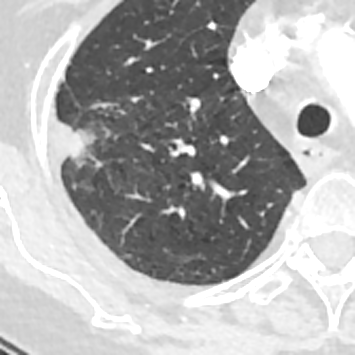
CT of the lungs, eight magnified axial slices from top to bottom, lung window settings.
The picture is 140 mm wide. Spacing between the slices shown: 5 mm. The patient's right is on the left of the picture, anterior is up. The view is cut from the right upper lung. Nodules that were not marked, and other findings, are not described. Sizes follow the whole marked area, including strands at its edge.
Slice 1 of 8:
A solid lung mass is seen in the right upper zone; it measures about 16 x 10 mm on this slice. This slice passes near its upper edge.
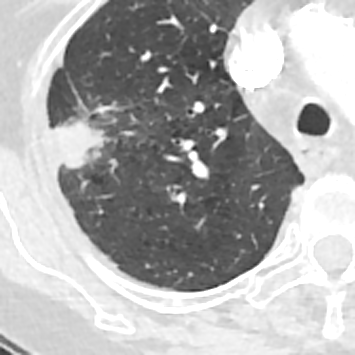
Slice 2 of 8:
At this level it is about 22 x 20 mm.
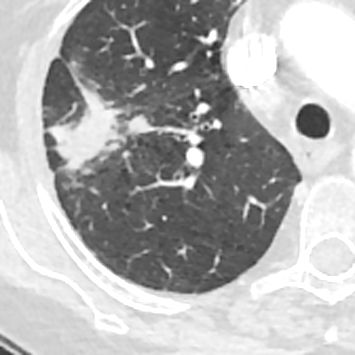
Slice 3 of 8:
It measures about 32 x 26 mm on this slice.
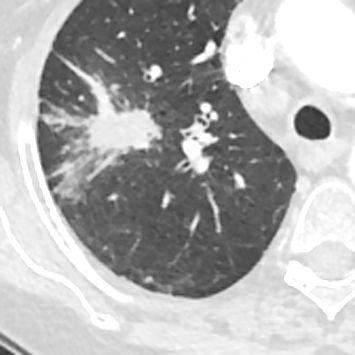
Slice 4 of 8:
It measures about 42 x 24 mm on this slice. It is dense throughout, with no ground-glass part.
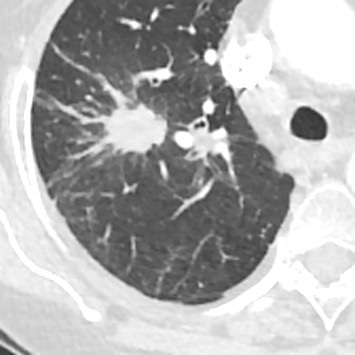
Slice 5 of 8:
About 31 x 22 mm here.
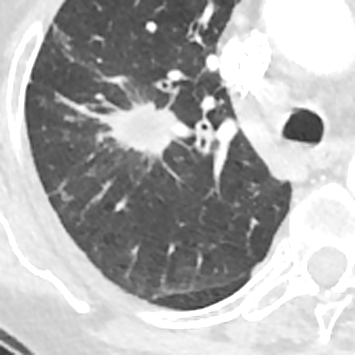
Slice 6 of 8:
At this level it is about 43 x 19 mm.
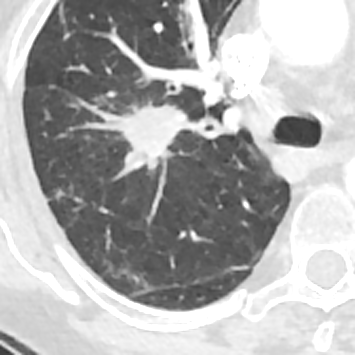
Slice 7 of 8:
At this level it is about 38 x 25 mm.
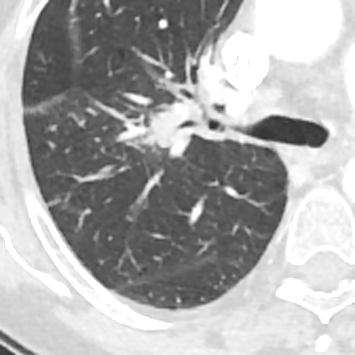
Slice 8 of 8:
At this level it is about 16 x 14 mm. This slice passes near its lower edge.
Impression: Solid lung mass in the upper zone of the right lung. It is 38 x 25 mm at its widest and spans 39 mm craniocaudally.